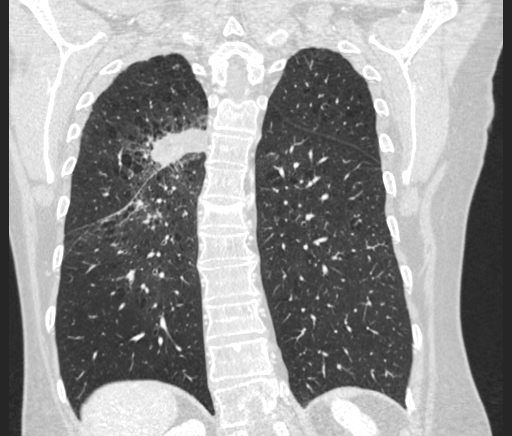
CT of the chest with intravenous contrast, coronal reconstruction, lung window (level -500, width 1500 HU).
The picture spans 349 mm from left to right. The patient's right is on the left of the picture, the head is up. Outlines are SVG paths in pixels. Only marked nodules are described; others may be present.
FINDINGS: Solid lung mass in the right lung, about 42 x 20 mm. Its edge follows M208 134L198 129L169 134L153 143L151 155L164 166L174 162L185 152L206 150L209 146Z.